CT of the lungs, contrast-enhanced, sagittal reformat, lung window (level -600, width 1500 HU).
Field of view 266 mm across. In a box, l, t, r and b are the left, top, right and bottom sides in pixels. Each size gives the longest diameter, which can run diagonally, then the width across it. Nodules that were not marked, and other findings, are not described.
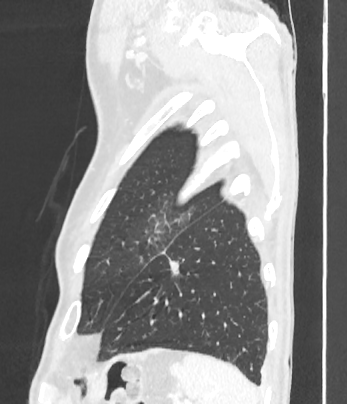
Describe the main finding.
This plane shows a solid nodule of about 13 by 10 mm in the lower zone.
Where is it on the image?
It lies within l=169, t=261, r=180, b=274.